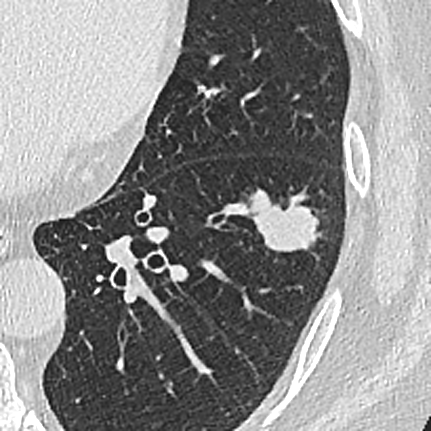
Chest CT, axial image, magnified, lung window settings.
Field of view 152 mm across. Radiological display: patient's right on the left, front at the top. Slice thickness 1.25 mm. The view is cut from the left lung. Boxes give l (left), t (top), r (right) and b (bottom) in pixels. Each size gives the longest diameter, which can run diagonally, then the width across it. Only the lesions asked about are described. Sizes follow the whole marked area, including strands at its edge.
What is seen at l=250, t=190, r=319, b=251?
Solid lung mass in the left lung, about 2.8 x 2.0 cm.